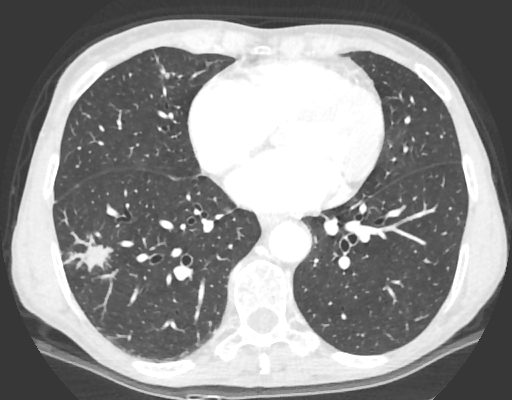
CT of the chest with intravenous contrast, transverse slice, lung window settings.
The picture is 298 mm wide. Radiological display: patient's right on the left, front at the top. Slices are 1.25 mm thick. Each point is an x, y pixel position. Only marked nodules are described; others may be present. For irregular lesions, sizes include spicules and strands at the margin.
This slice shows an irregular nodule or cluster of touching nodules of about 2.4 x 1.8 cm in the right lower zone. It lies at (95, 255).